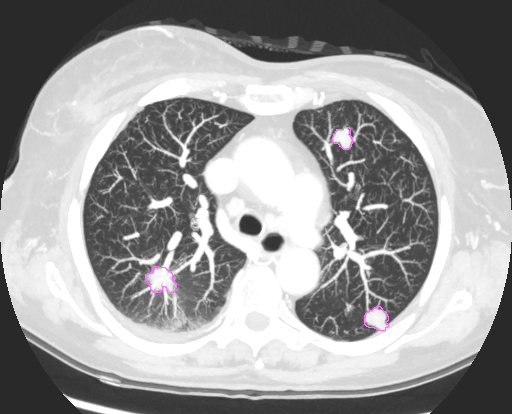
Thoracic CT with intravenous contrast, axial maximum intensity projection, 10 mm slab, lung window (level -550, width 1400 HU).
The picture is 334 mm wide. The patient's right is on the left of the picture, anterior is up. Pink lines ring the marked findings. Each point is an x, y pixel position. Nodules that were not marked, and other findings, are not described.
This projection shows three pulmonary nodules. (1) Solid nodule, 2.1 x 1.7 cm, in the right lung, posteriorly, at (160, 277). (2) 1.4 x 1.3 cm solid nodule in the left upper lobe, anteriorly, at (343, 137). (3) Solid nodule, 1.6 x 1.4 cm, in the left upper lung, posteriorly, at (376, 318).